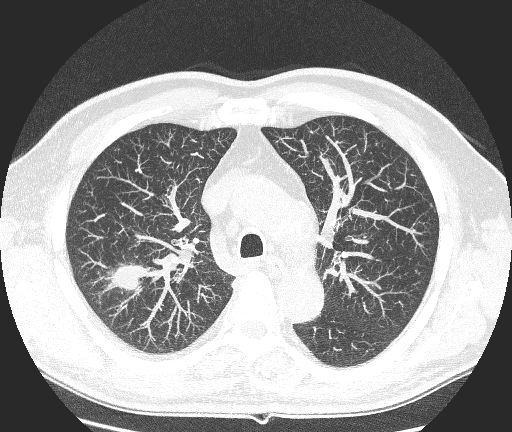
CT of the chest, 10 mm axial MIP, lung window (level -550, width 1400 HU).
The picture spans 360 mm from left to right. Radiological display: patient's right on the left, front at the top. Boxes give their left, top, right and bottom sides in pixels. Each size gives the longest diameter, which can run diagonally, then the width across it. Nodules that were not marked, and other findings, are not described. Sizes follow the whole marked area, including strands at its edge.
{"findings": "An irregularly shaped solid lung mass is seen in the right upper lobe; it measures about 34 x 23 mm on this projection.", "position": "It lies within left=105, top=261, right=149, bottom=291.", "impression": "Right upper lobe: solid lung mass, 34 mm."}